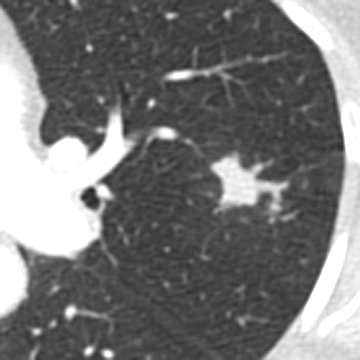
Chest CT, magnified transverse slice, lung window.
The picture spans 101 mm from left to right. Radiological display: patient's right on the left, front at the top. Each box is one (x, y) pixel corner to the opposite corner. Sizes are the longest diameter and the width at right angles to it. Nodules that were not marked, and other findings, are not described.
A solid nodule is seen in the lung; it measures about 16 x 12 mm on this slice. Location on the image: (213, 158) to (259, 206).